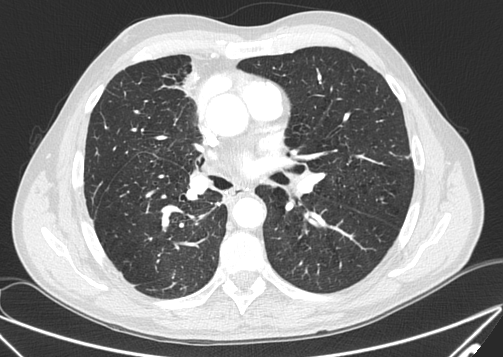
Chest CT, contrast-enhanced, seven axial slices from top to bottom, lung window.
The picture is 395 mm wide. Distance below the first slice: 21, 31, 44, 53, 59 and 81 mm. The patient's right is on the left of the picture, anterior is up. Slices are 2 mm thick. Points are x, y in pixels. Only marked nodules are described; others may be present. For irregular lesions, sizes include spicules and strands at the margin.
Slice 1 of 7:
No nodule is recorded at this level.
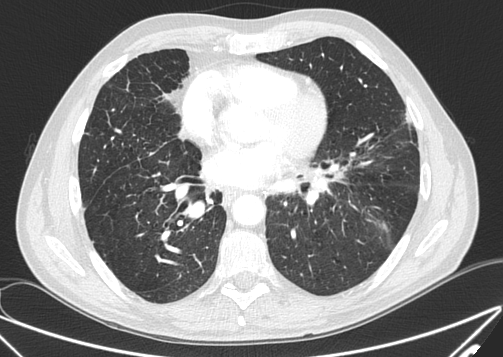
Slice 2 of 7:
This slice shows a solid nodule of about 1.2 x 0.6 cm in the left lung. Location on the image: (340, 175).
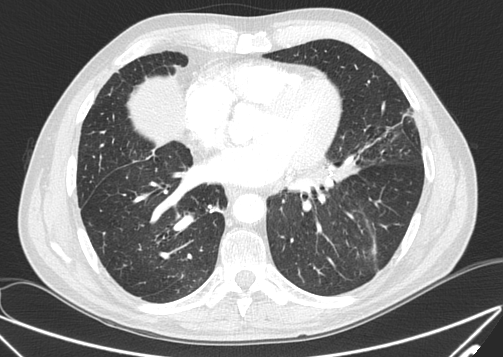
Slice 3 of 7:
There is a solid nodule in the left lung, measuring about 2.2 x 1.2 cm. It is of uniform soft-tissue density and hides the vessels within it. Position: (345, 171).
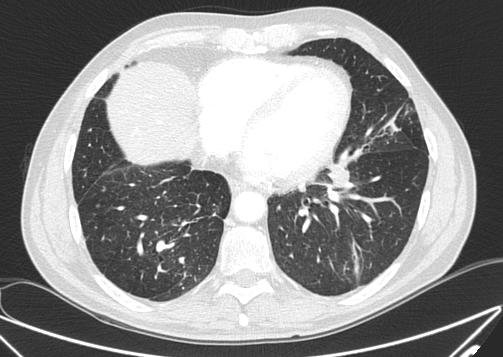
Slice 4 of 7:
There is a solid mass in the left lower zone, measuring about 2.3 x 1.9 cm. Location on the image: (340, 177).
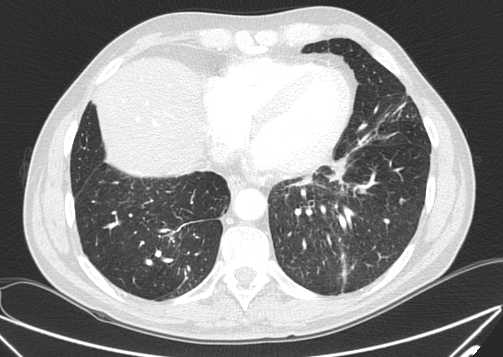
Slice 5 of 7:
Solid mass in the left lower zone, about 2.6 x 1.7 cm. It lies at (338, 167).
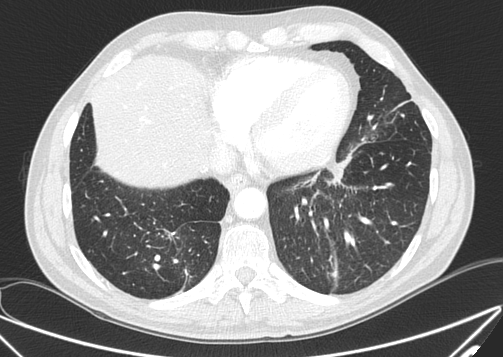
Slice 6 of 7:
There is a solid mass in the left lower lung, measuring about 2.8 x 1.2 cm. Position: (338, 170).
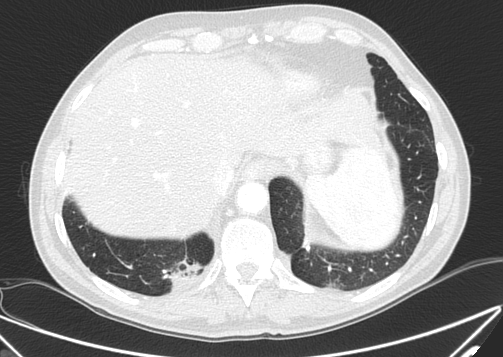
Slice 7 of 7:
No nodule is recorded at this level.
Summary: Two nodules are seen on these slices in the left lung.